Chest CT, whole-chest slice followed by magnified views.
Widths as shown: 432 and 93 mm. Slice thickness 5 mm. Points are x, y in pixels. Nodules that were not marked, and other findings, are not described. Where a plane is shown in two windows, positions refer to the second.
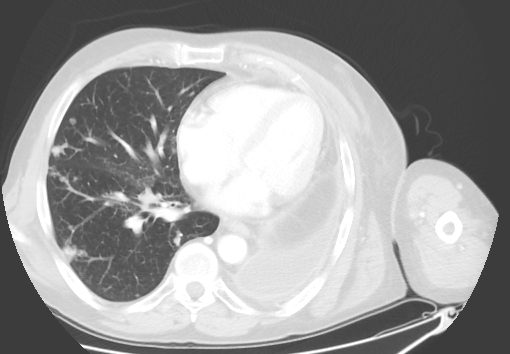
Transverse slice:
Five nodules are seen on this slice. (1) 11 by 9 mm nodule in the right lung, against the costal pleura, at (57, 150). (2) Solid nodule, 14 by 10 mm, in the right lung, posteriorly, against the costal pleura, at (70, 252). (3) 7 mm nodule in the right lung, anteriorly, close to the pleura, at (72, 121). (4) 3 mm nodule, posteriorly, abutting the pleura, at (137, 295). (5) 8 by 6 mm nodule, posteriorly, at (177, 241).
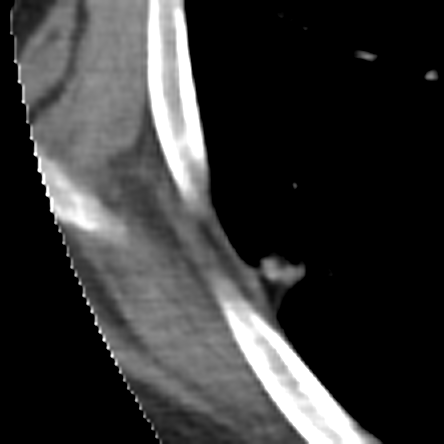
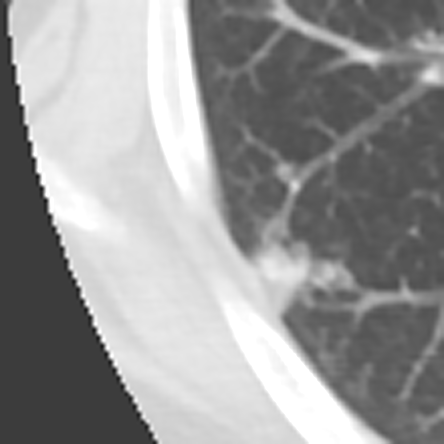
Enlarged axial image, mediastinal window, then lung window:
There is a solid nodule in the right lung, in contact with the chest wall pleura, measuring about 14 by 10 mm.
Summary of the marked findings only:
These slices show multiple nodules.